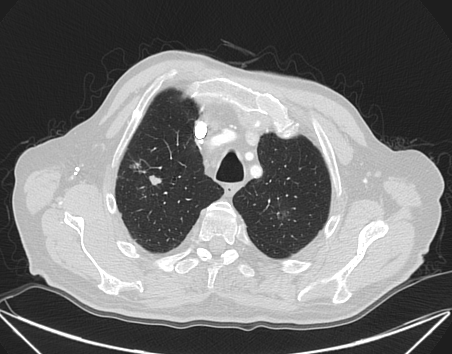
CT of the chest, contrast-enhanced, transverse slice, lung window.
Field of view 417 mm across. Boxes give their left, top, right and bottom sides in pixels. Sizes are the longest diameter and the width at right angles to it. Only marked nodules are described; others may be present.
Solid nodule in the right apical lung, about 12 x 8 mm. It lies within left=150, top=176, right=161, bottom=185.